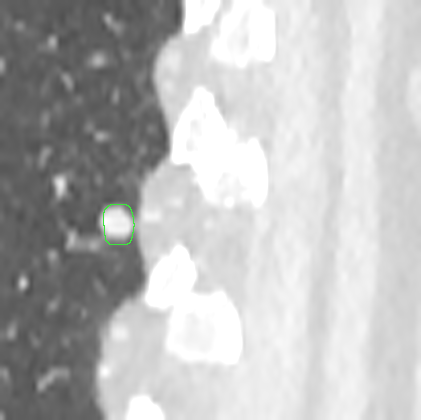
Thoracic CT, sagittal reconstruction, magnified, lung window settings.
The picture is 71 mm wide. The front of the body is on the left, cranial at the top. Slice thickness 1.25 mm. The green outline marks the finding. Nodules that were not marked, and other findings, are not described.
On this image: This plane shows a nodule of about 0.7 x 0.6 cm in the lung.
Impression: Nodule in the lung, mean diameter 0.6 cm.